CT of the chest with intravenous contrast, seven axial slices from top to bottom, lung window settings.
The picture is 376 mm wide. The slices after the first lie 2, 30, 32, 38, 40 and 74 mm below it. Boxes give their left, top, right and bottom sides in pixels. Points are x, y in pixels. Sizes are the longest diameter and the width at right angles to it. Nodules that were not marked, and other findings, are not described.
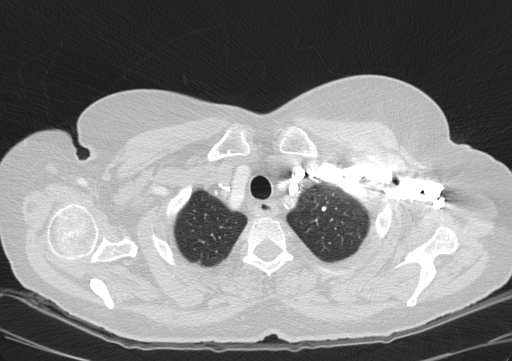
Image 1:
A nodule is seen in the left upper zone; it measures about 4 mm on this slice. Location on the image: (324, 208).
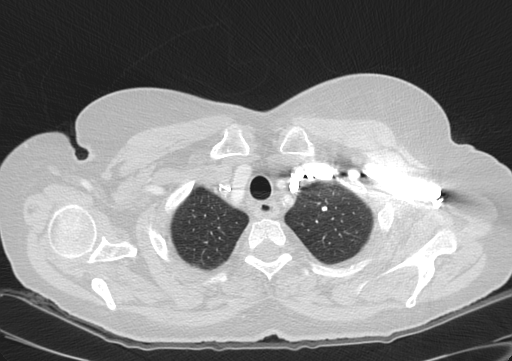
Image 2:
Nodule in the upper zone of the left lung, away from the chest wall, about 5 mm. It lies at (324, 209).
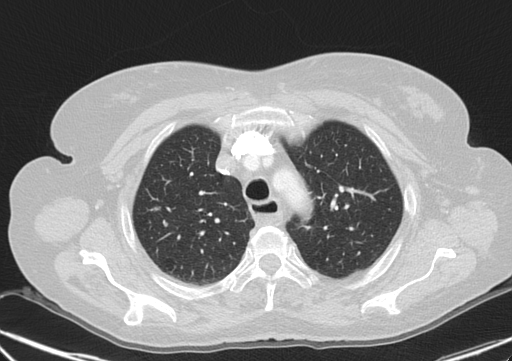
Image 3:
A subsolid nodule is seen in the right upper lobe, surrounded by aerated lung; it measures about 5 x 3 mm on this slice. It is mainly of ground-glass density. Position: left=155, top=207, right=161, bottom=211.
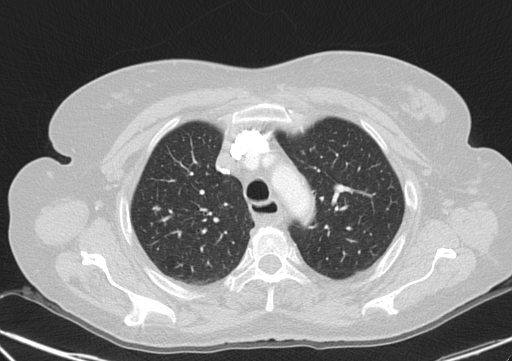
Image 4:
This slice shows a subsolid nodule of about 4 mm in the right upper lobe, surrounded by aerated lung. It lies at (157, 208).
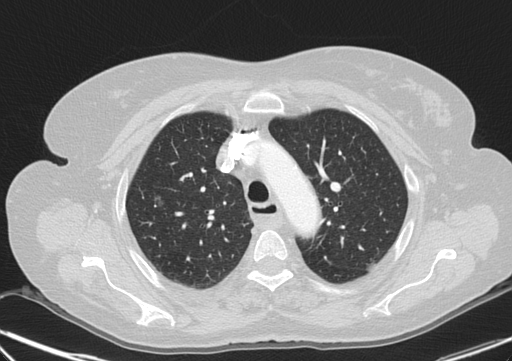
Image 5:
There is an irregular nodule or cluster of touching nodules in the right upper lobe, away from the chest wall, measuring about 6 x 4 mm. Location on the image: (161, 202).
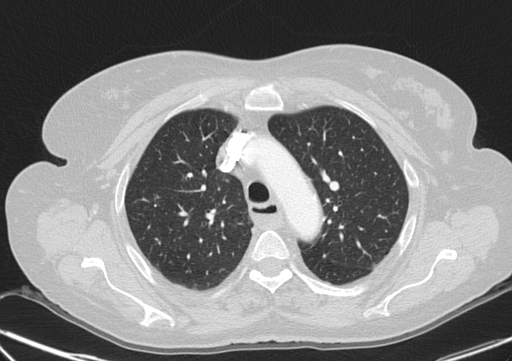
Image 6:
There is a subsolid nodule in the right upper lobe, measuring about 3 mm. It lies at (158, 197).
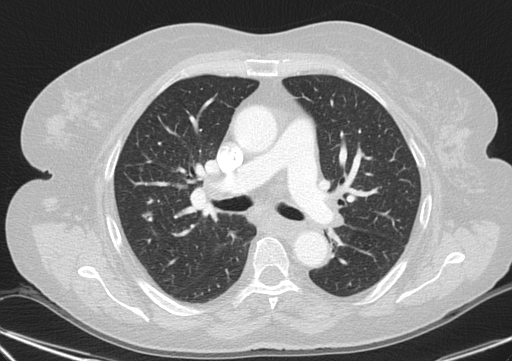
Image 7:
Nodule in the right mid zone, away from the chest wall, about 7 x 5 mm. It lies within left=145, top=211, right=152, bottom=217.
IMPRESSION: These slices show multiple nodules in both lungs.